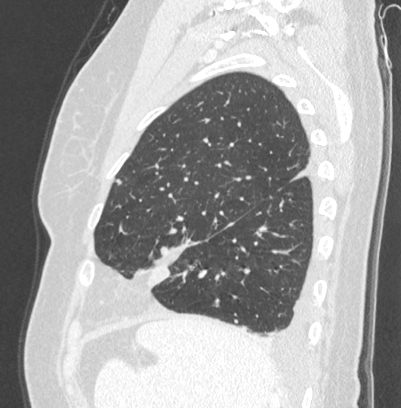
Chest CT, sagittal reconstruction, lung window.
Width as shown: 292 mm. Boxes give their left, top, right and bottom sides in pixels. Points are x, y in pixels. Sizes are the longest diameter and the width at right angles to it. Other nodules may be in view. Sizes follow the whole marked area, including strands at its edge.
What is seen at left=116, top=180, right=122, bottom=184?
Solid nodule in the mid lung, anteriorly, about 5 mm.
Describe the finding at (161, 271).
Irregular mass or group of merging nodules in the lower lung, about 42 x 19 mm. It is of uniform soft-tissue density and hides the vessels within it.